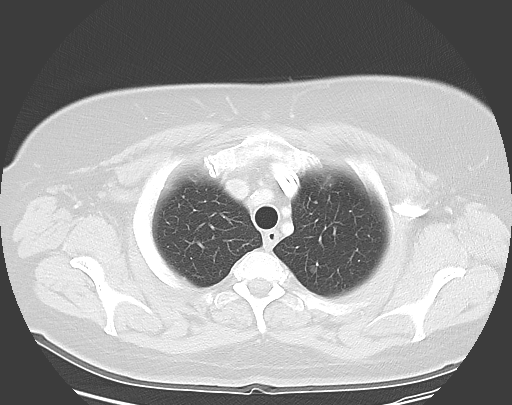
Chest CT, seven axial slices from top to bottom, lung window (level -600, width 1600 HU).
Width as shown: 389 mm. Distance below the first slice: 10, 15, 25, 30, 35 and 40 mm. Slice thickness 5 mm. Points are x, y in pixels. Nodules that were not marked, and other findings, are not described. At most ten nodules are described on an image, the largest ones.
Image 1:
A lung nodule is seen in the left apical zone, posterior; it measures about 6 mm on this slice. Location on the image: (313, 269).
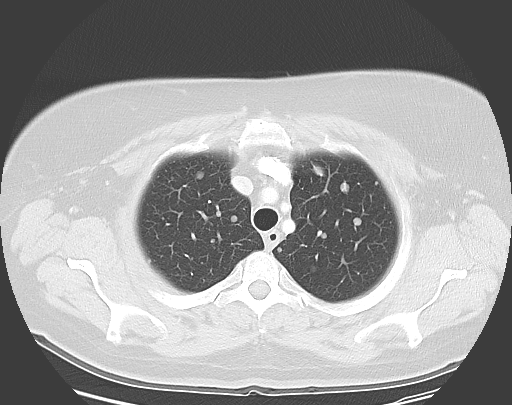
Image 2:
This slice shows ten pulmonary nodules. (1) 7 mm lung nodule in the right upper lung, anteriorly, at (200, 175). (2) Lung nodule, 4 mm, in the right upper zone, surrounded by aerated lung, at (213, 240). (3) 6 mm lung nodule in the right apical zone, away from the chest wall, at (218, 213). (4) Lung nodule, 6 mm, in the right upper zone, surrounded by aerated lung, at (234, 218). (5) 4 mm lung nodule, at (279, 249). (6) Lung nodule, 9 x 7 mm, in the left upper zone, anterior, at (318, 171). (7) Lung nodule, 5 mm, in the left upper zone, surrounded by aerated lung, at (324, 236). (8) 9 x 7 mm lung nodule in the left upper zone, anterior, surrounded by aerated lung, at (345, 188). (9) 7 mm lung nodule in the upper zone of the left lung, surrounded by aerated lung, at (357, 221). (10) Lung nodule, 4 mm, in the left upper lung, anterior, peripheral, at (376, 183).
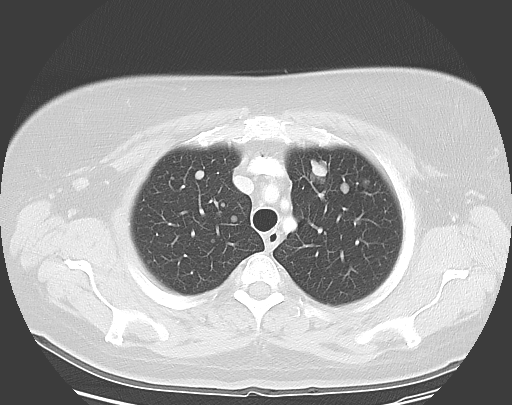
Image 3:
Seven nodules are seen on this slice. (1) 3 mm lung nodule in the right upper zone, anteriorly, at (172, 177). (2) 10 x 8 mm lung nodule in the upper zone of the right lung, anteriorly, surrounded by aerated lung, at (199, 174). (3) Lung nodule, 3 mm, in the right upper zone, surrounded by aerated lung, at (213, 240). (4) Lung nodule, 4 mm, in the upper zone of the right lung, surrounded by aerated lung, at (222, 204). (5) Lung nodule, 5 mm, in the upper zone of the right lung, surrounded by aerated lung, at (234, 219). (6) 16 x 12 mm lung nodule in the left upper zone, anteriorly, at (319, 168). (7) Lung nodule, 10 x 7 mm, in the left upper zone, anterior, surrounded by aerated lung, at (345, 188).
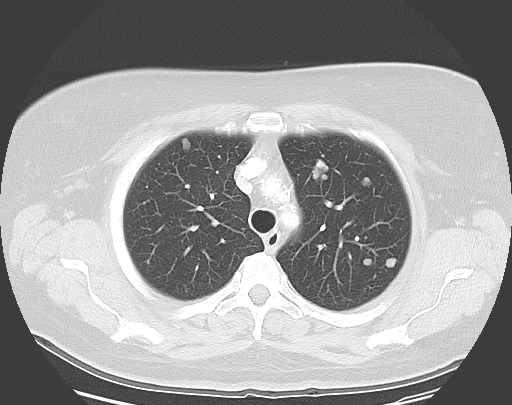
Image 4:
Five nodules are seen on this slice. (1) 11 x 8 mm lung nodule in the right upper lung, anterior, peripheral, at (185, 143). (2) 17 x 16 mm lung nodule in the left upper zone, anteriorly, at (320, 167). (3) 8 mm lung nodule in the left upper zone, anterior, at (366, 182). (4) Lung nodule, 7 mm, in the left upper lung, posteriorly, away from the chest wall, at (367, 262). (5) 10 x 7 mm lung nodule in the upper zone of the left lung, posteriorly, subpleural, at (391, 262).
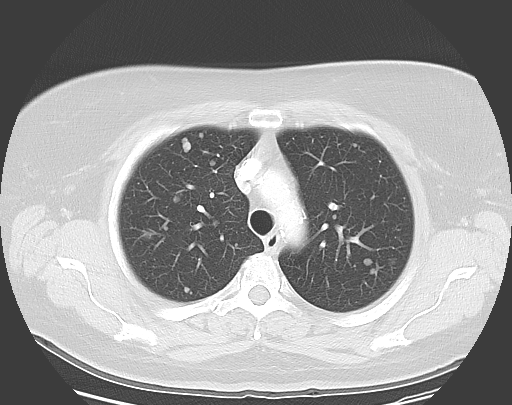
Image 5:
This slice shows at least eight nodules. (1) 7 mm lung nodule in the upper zone of the right lung, at (177, 199). (2) 11 x 8 mm lung nodule in the right upper lung, anteriorly, subpleural, at (187, 146). (3) Irregular nodule or cluster of touching nodules, 4 mm, in the upper zone of the right lung, posteriorly, close to the pleura, at (186, 289). (4) 4 mm lung nodule in the upper zone of the right lung, anteriorly, subpleural, at (201, 135). (5) 6 x 4 mm lung nodule in the right upper zone, anterior, away from the chest wall, at (213, 162). (6) 4 mm lung nodule in the upper zone of the left lung, away from the chest wall, at (335, 216). (7) 7 x 5 mm lung nodule in the left upper zone, posterior, surrounded by aerated lung, at (366, 262). (8) 6 x 4 mm lung nodule in the left upper lung, posterior, away from the chest wall, at (373, 270).
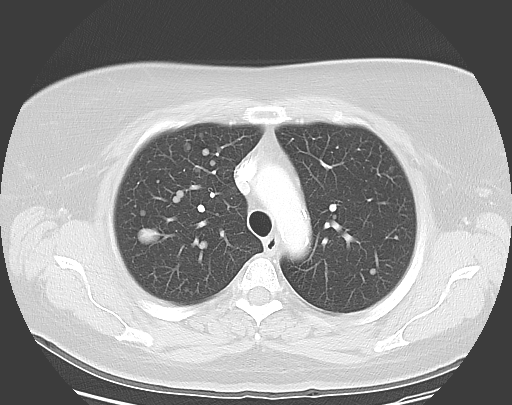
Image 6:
There are 11 pulmonary nodules on this slice. (1) 5 mm lung nodule in the right upper zone, away from the chest wall, at (143, 212). (2) Lung nodule, 17 x 11 mm, in the upper zone of the right lung, surrounded by aerated lung, at (146, 235). (3) Lung nodule, 12 x 8 mm, in the right upper zone, away from the chest wall, at (180, 194). (4) 7 mm lung nodule in the right upper lung, anteriorly, at (188, 146). (5) Lung nodule, 4 mm, in the right upper zone, anteriorly, subpleural, at (201, 135). (6) 7 mm lung nodule in the right upper lung, at (203, 244). (7) Lung nodule, 5 mm, in the right upper lung, anterior, away from the chest wall, at (205, 152). (8) Lung nodule, 5 mm, in the upper zone of the right lung, anteriorly, surrounded by aerated lung, at (212, 162). (9) 6 mm lung nodule in the upper zone of the left lung, posteriorly, surrounded by aerated lung, at (373, 271). (10) Lung nodule, 4 mm, in the left upper lung, at (396, 238).
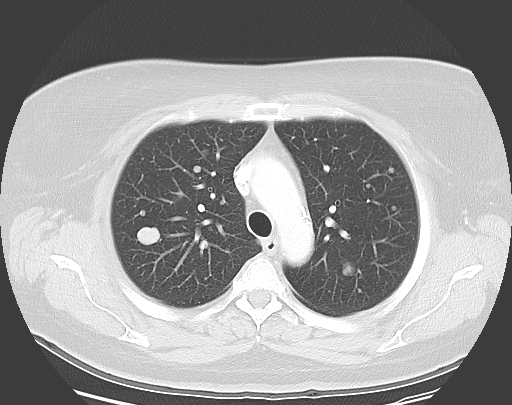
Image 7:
This slice shows nine pulmonary nodules. (1) 5 mm lung nodule in the upper zone of the right lung, at (142, 213). (2) 18 x 15 mm lung nodule in the right upper lung, away from the chest wall, at (148, 235). (3) 8 x 6 mm lung nodule in the right upper zone, anteriorly, away from the chest wall, at (197, 169). (4) 9 x 7 mm lung nodule in the right upper lung, away from the chest wall, at (204, 245). (5) 6 mm lung nodule in the upper zone of the right lung, anterior, surrounded by aerated lung, at (206, 151). (6) 11 x 10 mm lung nodule in the left upper lung, posteriorly, at (347, 268). (7) 5 mm lung nodule in the upper zone of the left lung, surrounded by aerated lung, at (368, 186). (8) Lung nodule, 4 mm, in the upper zone of the left lung, anteriorly, peripheral, at (390, 169). (9) Lung nodule, 5 mm, in the left upper lung, surrounded by aerated lung, at (394, 208).
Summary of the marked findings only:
These slices show multiple nodules in both lungs.